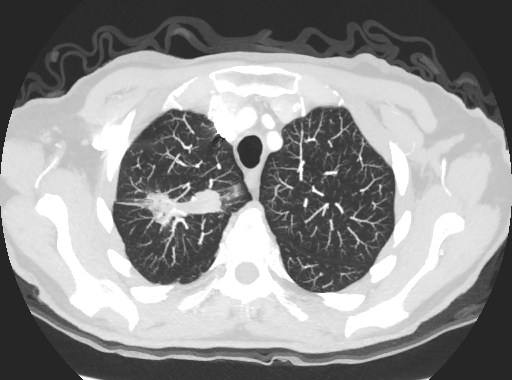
Thoracic CT, axial MIP over 9 mm, lung window (level -500, width 1500 HU).
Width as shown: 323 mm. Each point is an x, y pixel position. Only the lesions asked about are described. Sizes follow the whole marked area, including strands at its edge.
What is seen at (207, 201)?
Lobulated or irregular solid mass in the upper zone of the right lung, about 5.0 x 2.8 cm.